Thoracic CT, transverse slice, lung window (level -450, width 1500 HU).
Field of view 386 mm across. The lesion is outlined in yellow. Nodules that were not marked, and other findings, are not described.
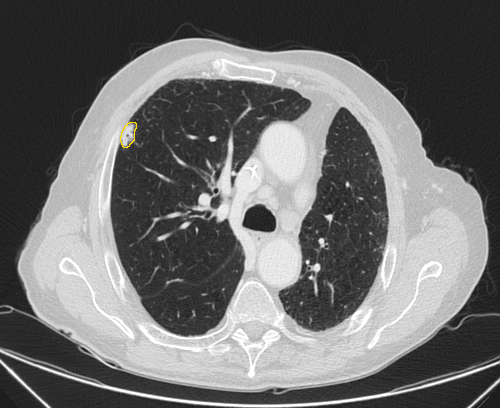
Description: This slice shows a solid lung nodule of about 20 by 10 mm in the right upper lobe, anteriorly, against the costal pleura.
IMPRESSION: 20 mm solid lung nodule in the right upper lobe.